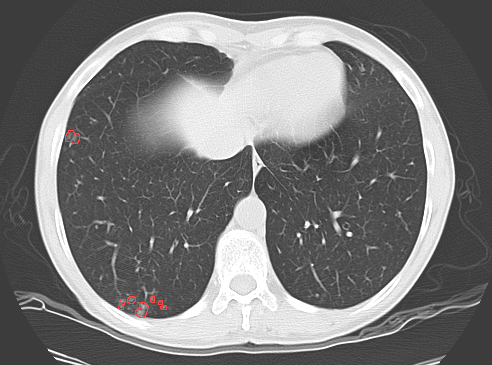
Chest CT, axial slice, lung window.
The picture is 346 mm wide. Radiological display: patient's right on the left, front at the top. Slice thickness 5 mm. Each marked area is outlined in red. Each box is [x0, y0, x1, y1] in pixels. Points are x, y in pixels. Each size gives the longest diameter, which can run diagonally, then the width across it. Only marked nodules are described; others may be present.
FINDINGS: This slice shows at least seven nodules. (1) Nodule, 1.0 x 0.9 cm, in the right lower zone, abutting the pleura, within [66, 131, 78, 142]. (2) Cluster of touching nodules or irregular nodule, 0.4 x 0.3 cm, in the right lower zone, posteriorly, abutting the pleura, at (122, 301). (3) Nodule, 0.5 x 0.4 cm, in the right lower zone, posteriorly, peripheral, within [128, 297, 134, 302]. (4) Irregular nodule or cluster of touching nodules, 1.0 x 0.7 cm, in the right lower zone, posterior, abutting the pleura, within [136, 303, 147, 316]. (5) 0.3 x 0.2 cm nodule in the lower zone of the right lung, posterior, at (152, 298). (6) 0.2 x 0.2 cm nodule in the lower zone of the right lung, posteriorly, at (160, 302). (7) 0.3 x 0.2 cm nodule in the lower zone of the right lung, posterior, subpleural, at (164, 307).
Summary: Multiple pulmonary nodules in the right lung, up to 1.0 cm here.